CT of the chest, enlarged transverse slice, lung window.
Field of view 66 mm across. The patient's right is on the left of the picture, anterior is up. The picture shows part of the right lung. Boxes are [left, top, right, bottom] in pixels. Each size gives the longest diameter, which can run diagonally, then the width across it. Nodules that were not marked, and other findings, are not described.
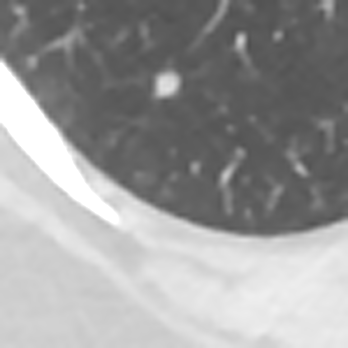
Findings: Pulmonary nodule in the right lung, away from the chest wall, about 6 mm. Position: [153, 74, 180, 101].
Conclusion: 6 mm pulmonary nodule in the right lung.